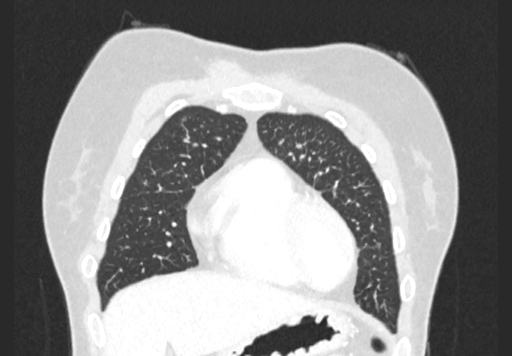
CT of the lungs with intravenous contrast, coronal reconstruction, lung window.
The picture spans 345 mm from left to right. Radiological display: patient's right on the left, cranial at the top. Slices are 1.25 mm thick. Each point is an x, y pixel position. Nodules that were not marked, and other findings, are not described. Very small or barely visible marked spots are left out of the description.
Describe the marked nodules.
This plane shows at least four nodules. (1) Pulmonary nodule, 4 mm, in the right upper zone, at (184, 119). (2) Solid pulmonary nodule, 4 mm, in the right lung, at (185, 139). (3) 4 mm solid pulmonary nodule in the right lung, at (196, 144). (4) 4 mm pulmonary nodule in the mid zone of the left lung, at (298, 145).